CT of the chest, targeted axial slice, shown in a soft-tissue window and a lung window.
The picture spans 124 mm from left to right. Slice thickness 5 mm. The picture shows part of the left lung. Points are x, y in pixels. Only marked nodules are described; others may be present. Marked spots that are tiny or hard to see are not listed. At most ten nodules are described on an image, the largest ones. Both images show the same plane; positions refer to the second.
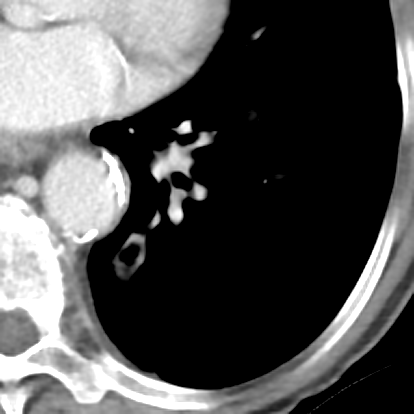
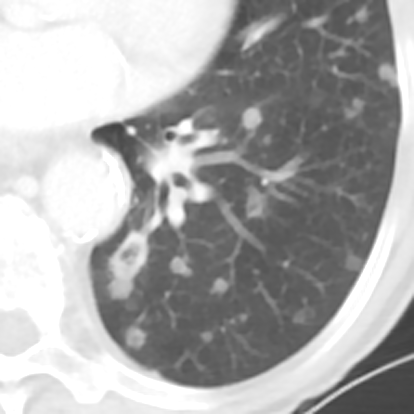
On this image: Numerous pulmonary nodules are seen on this slice. (1) 23 by 11 mm nodule in the left lung, at (130, 259). (2) 8 by 6 mm nodule in the left lung, at (131, 337). (3) 6 mm nodule in the left lung, away from the chest wall, at (180, 265). (4) 5 mm nodule in the left lung, surrounded by aerated lung, at (219, 288). (5) 7 mm nodule in the left lung, surrounded by aerated lung, at (252, 118). (6) Nodule, 10 by 7 mm, in the left lung, away from the chest wall, at (255, 200). (7) Nodule, 6 mm, in the left lung, against the costal pleura, at (353, 263). (8) Nodule, 9 by 5 mm, in the left lung, at (356, 108). (9) Nodule, 6 mm, in the left lung, subpleural, at (362, 15). (10) 8 by 5 mm nodule in the left lung, abutting the pleura, at (387, 73).
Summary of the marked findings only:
Multiple pulmonary nodules, up to 23 mm here.